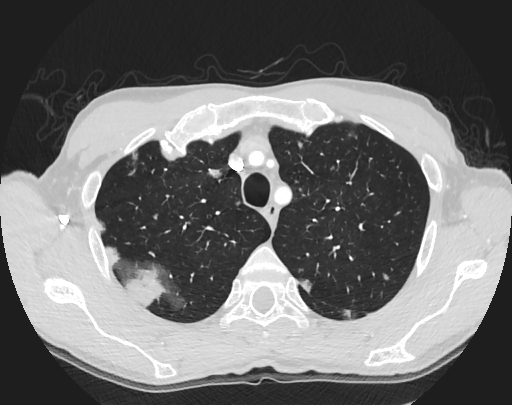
Chest CT, contrast-enhanced, axial image, lung window.
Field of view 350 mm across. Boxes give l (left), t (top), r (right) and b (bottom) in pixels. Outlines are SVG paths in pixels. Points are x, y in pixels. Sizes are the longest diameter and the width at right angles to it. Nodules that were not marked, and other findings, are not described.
On this image: There are eight pulmonary lesions on this slice. (1) Pulmonary nodule, 6 x 3 mm, in the right upper zone, anterior, at (135, 157). (2) 70 x 30 mm part-solid mass in the right upper lung, posterior, in contact with the chest wall pleura, outline M104 244L109 263L124 291L146 307L156 299L174 309H183L185 300L176 283L161 265L154 261L134 262L125 259L112 245Z. (3) 11 x 8 mm pulmonary nodule in the right upper lung, anteriorly, outline M222 175L220 168L212 170L208 169L211 176L215 178L220 177Z. (4) Pulmonary nodule, 4 mm, in the right upper lung, surrounded by aerated lung, at (238, 203). (5) 5 x 3 mm pulmonary nodule in the left upper lung, anteriorly, at (300, 142). (6) Pulmonary nodule, 12 x 7 mm, in the left upper lung, posteriorly, against the mediastinum or hilum, within l=299, t=279, r=312, b=294. (7) 6 mm pulmonary nodule in the left upper zone, posteriorly, within l=344, t=310, r=351, b=318. (8) 5 x 3 mm pulmonary nodule in the left upper zone, posteriorly, peripheral, at (386, 277).
Impression: Eight pulmonary lesions in both lungs, the largest 70 mm on this slice.